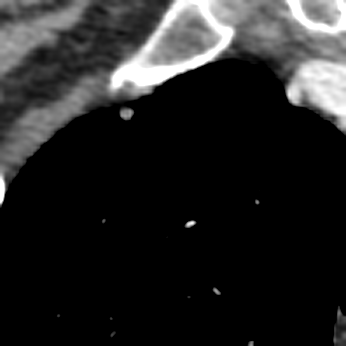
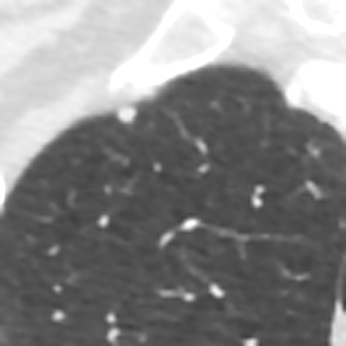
Thoracic CT, magnified axial image, shown in a soft-tissue window and a lung window.
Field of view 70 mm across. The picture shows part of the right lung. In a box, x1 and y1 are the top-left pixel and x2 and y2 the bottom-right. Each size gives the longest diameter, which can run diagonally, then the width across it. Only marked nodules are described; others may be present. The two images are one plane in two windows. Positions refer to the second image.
On this image: There is a pulmonary nodule in the right lung, against the costal pleura, measuring about 4 mm. Location on the image: x1=119 y1=108 x2=135 y2=125.
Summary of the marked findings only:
Pulmonary nodule in the right lung, 4 mm in average diameter.